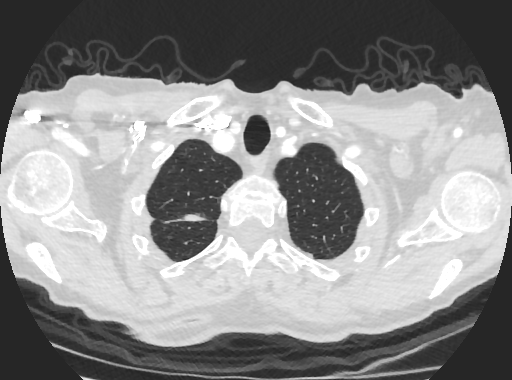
CT of the lungs, five axial slices from top to bottom, lung window.
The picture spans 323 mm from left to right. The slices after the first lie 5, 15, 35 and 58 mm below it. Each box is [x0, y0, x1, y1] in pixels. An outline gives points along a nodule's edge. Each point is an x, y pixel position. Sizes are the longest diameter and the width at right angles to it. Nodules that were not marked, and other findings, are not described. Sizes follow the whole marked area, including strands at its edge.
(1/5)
This slice shows an elongated opacity of about 27 by 5 mm in the right upper lung. It is larger on the slices below. Its edge follows 207,219 193,214 186,214 180,219 165,222 168,223.
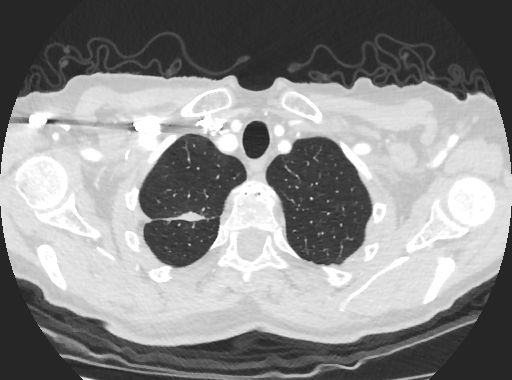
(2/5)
It measures about 27 by 7 mm on this slice. It is larger on the slices below. Position: [163, 212, 205, 222].
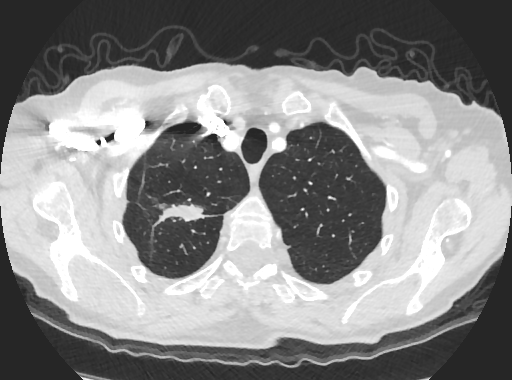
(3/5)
The mass measures about 29 by 11 mm here. Its bounding box is [159, 205, 204, 221].
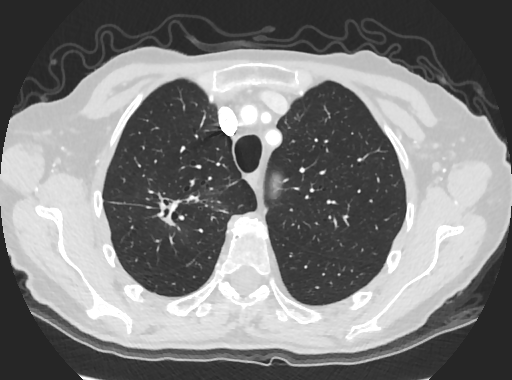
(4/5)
The mass measures about 10 by 7 mm here. This slice passes near its lower edge. Outline: 161,217 168,224 174,226 175,225 171,219 171,213 164,218.
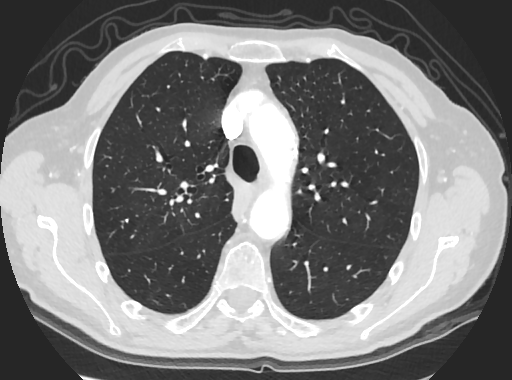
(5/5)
No nodule is marked on this slice.
Impression: Mass in the right upper lung, up to 29 mm on these images.